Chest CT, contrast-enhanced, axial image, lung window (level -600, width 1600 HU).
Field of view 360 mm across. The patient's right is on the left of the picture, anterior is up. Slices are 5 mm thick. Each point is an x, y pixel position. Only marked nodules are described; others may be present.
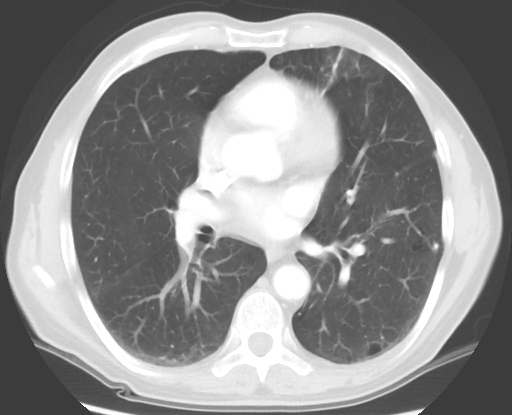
Findings: Solid nodule in the mid zone of the left lung, abutting the pleura, about 6 by 4 mm. Position: (436, 246).